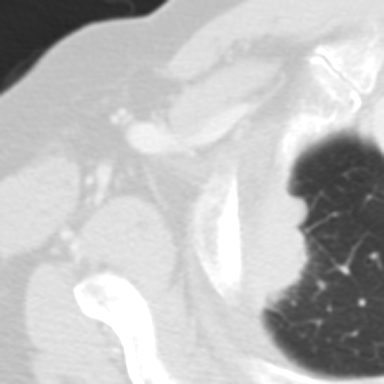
Chest CT, series of five magnified axial images, cranial to caudal, lung window.
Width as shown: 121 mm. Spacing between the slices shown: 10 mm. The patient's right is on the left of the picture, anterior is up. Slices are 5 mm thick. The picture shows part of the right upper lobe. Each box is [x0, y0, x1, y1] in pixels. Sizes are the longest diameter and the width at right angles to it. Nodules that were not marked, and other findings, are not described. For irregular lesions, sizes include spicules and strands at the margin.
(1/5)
There is a solid lung mass in the right upper lobe, measuring about 44 x 17 mm. It lies within [252, 179, 305, 314].
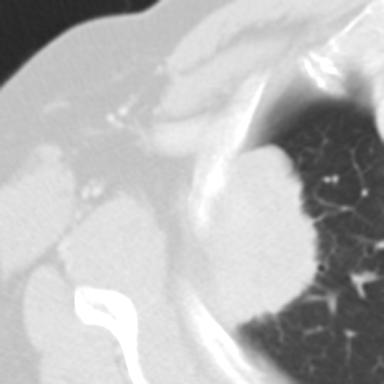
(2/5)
The lung mass measures about 60 x 36 mm here. Position: [210, 148, 317, 331].
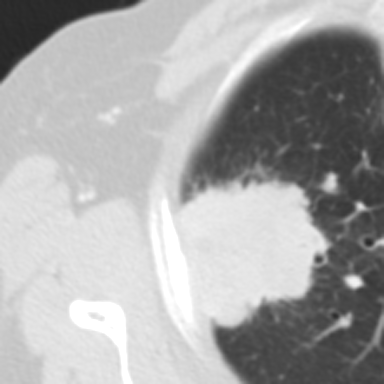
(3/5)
The lung mass measures about 50 x 48 mm here. It is dense throughout, with no ground-glass part. Its bounding box is [179, 184, 326, 326].
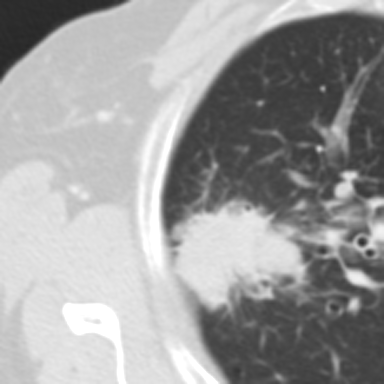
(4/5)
At this level it is about 42 x 31 mm. It lies within [174, 207, 305, 305].
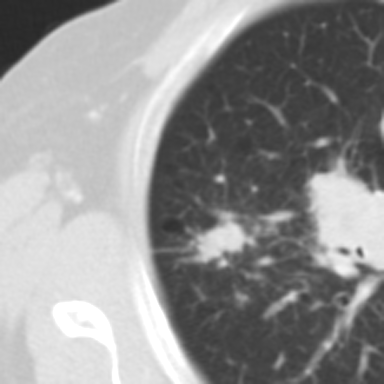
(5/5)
About 22 x 17 mm here. Its bounding box is [187, 212, 253, 260].
Conclusion: Solid lung mass in the right upper lobe, up to 60 mm on these images. A lung mass over 3 cm is treated as cancer until proven otherwise and usually needs PET/CT and tissue sampling.